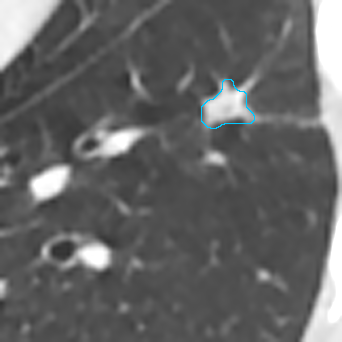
Thoracic CT, enlarged axial image, lung window settings.
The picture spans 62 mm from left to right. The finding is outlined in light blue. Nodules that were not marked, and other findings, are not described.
A solid nodule is seen in the lung; it measures about 0.9 x 0.9 cm on this slice.